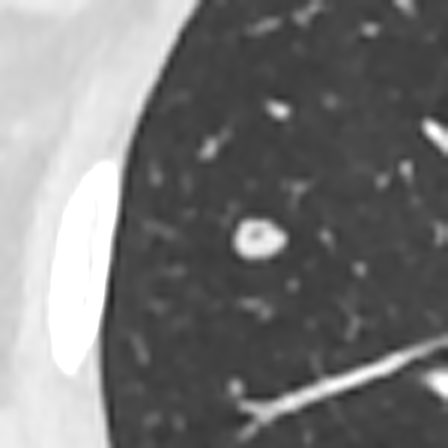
CT of the lungs, magnified transverse slice, lung window (level -550, width 1400 HU).
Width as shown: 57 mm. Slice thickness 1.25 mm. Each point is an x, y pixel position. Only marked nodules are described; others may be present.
Findings: A nodule is seen in the lung, surrounded by aerated lung; it measures about 0.8 x 0.5 cm on this slice. Location on the image: (270, 244).
IMPRESSION: Nodule in the lung, 0.6 cm in average diameter.